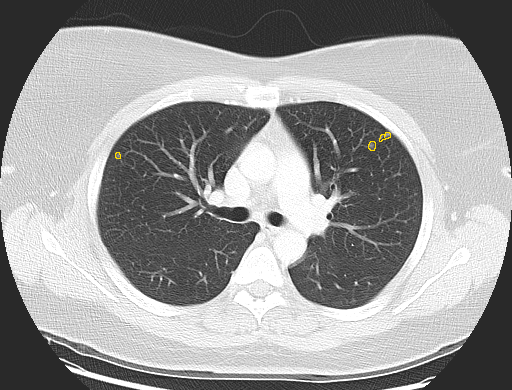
CT of the chest, axial slice, lung window (level -550, width 1400 HU).
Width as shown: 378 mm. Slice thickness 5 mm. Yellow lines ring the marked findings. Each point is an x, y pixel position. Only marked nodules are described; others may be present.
On this image: At least three nodules are seen on this slice. (1) Nodule, 4 mm, in the mid zone of the right lung, anteriorly, close to the pleura, at (117, 155). (2) Nodule, 6 by 4 mm, in the left mid lung, anteriorly, at (372, 145). (3) Irregular nodule or cluster of touching nodules, 4 mm, in the left mid zone, anteriorly, at (387, 134).
Summary: Multiple pulmonary nodules in both lungs, up to 6 mm here.